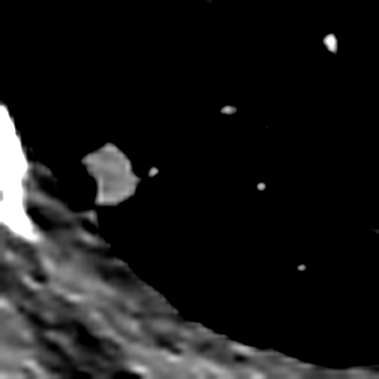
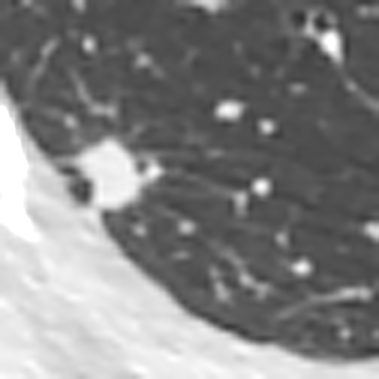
Thoracic CT, magnified transverse slice, shown in a soft-tissue window and a lung window.
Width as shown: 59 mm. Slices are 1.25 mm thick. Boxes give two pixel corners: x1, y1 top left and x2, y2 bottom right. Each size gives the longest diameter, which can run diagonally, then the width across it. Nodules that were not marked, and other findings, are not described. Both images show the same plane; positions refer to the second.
FINDINGS: This slice shows a solid nodule of about 12 x 10 mm in the lung, in contact with the chest wall pleura. It is dense throughout, with no ground-glass part. It is of soft-tissue attenuation, about 30 HU. It lies within x1=78 y1=144 x2=143 y2=215.
IMPRESSION: Solid nodule in the lung, 12 mm.